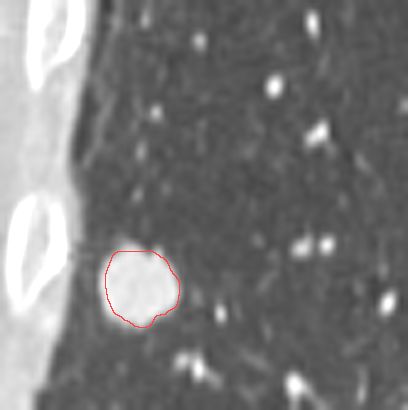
Thoracic CT, magnified coronal reformatted image, lung window settings.
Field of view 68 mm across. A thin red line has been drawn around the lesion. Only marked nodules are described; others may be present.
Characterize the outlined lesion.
This plane shows a solid nodule of about 1.3 x 1.2 cm in the lung.
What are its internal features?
It is of uniform soft-tissue density and hides the vessels within it.